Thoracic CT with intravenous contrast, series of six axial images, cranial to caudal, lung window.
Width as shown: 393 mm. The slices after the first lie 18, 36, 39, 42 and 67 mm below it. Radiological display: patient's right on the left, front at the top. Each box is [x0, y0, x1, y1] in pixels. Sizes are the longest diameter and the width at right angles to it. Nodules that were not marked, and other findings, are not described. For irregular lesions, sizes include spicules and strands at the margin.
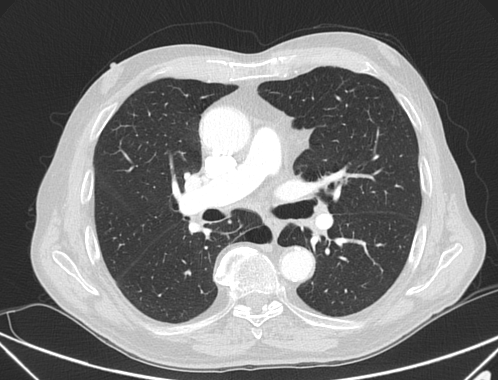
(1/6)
No marked nodule on this slice.
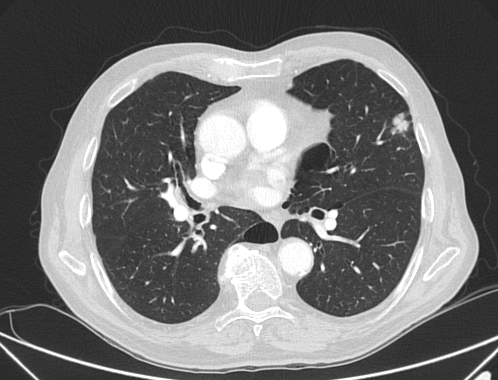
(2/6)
A solid lung nodule is seen in the left mid lung, anteriorly; it measures about 12 x 8 mm on this slice. This slice passes near its upper edge. Its bounding box is [395, 118, 406, 130].
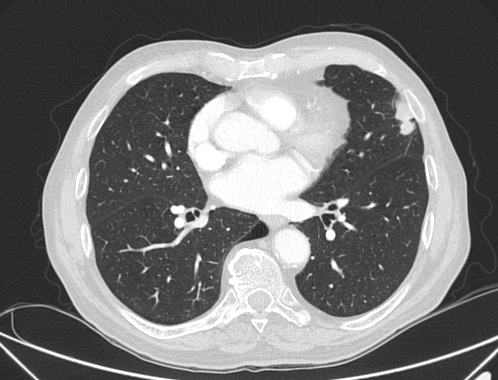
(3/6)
An irregularly shaped solid lung nodule is seen in the left mid zone, anteriorly, in contact with the chest wall pleura; it measures about 25 x 13 mm on this slice. It is dense throughout, with no ground-glass part. Location on the image: [396, 103, 413, 133].
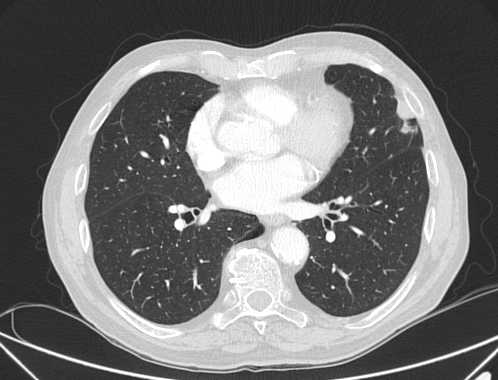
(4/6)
There is a solid lung nodule in the left mid lung, anteriorly, measuring about 19 x 11 mm. It lies within [397, 98, 414, 118].
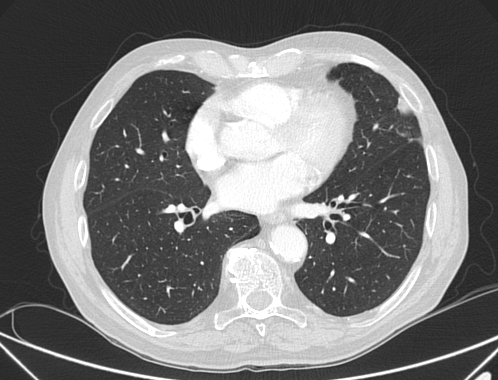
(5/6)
There is a solid lung nodule in the mid zone of the left lung, anterior, measuring about 11 x 7 mm. It is larger on the slices above. Its bounding box is [399, 99, 407, 111].
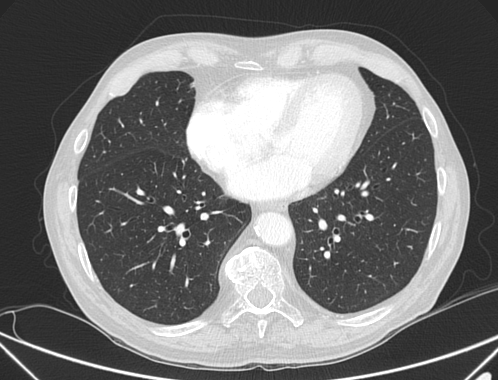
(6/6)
No marked nodule on this slice.
Summary: Solid lung nodule in the mid zone of the left lung, up to 25 mm on these images.